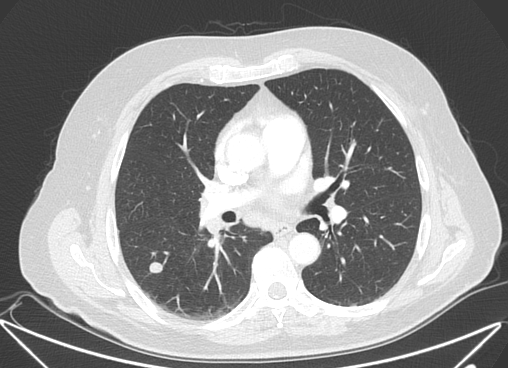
Thoracic CT, whole-chest slice followed by magnified views.
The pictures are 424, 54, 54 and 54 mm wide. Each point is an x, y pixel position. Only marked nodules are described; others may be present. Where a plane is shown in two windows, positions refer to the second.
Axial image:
There is a solid nodule in the right mid lung, posterior, measuring about 11 x 9 mm. Position: (155, 268).
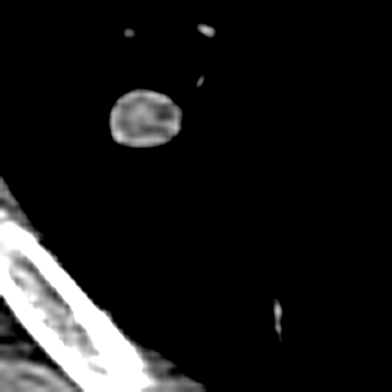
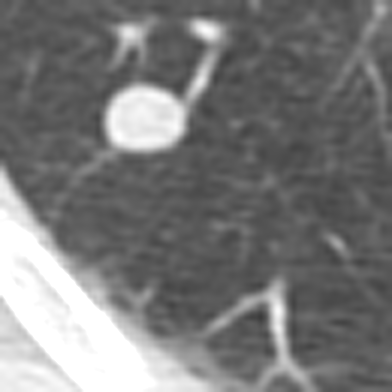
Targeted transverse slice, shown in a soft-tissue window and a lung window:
A solid nodule is seen in the lung; it measures about 11 x 9 mm on this slice.
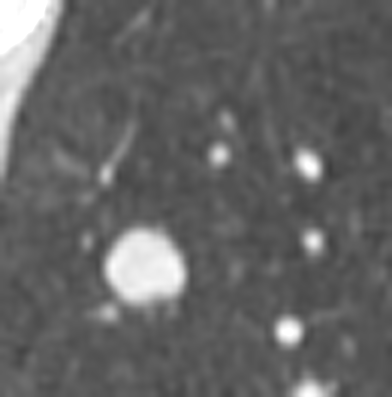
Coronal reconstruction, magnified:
A round solid nodule is seen in the lung; it measures about 12 x 11 mm on this plane.
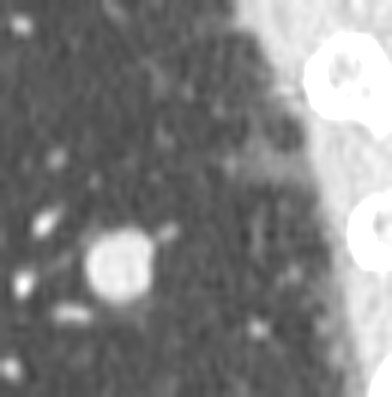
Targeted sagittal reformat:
A solid nodule is seen in the lung; it measures about 12 x 10 mm on this plane.
IMPRESSION: Solid nodule in the right mid lung. It measures 11 x 9 mm on its widest slice and 11 mm from top to bottom, volume about 590 mm³.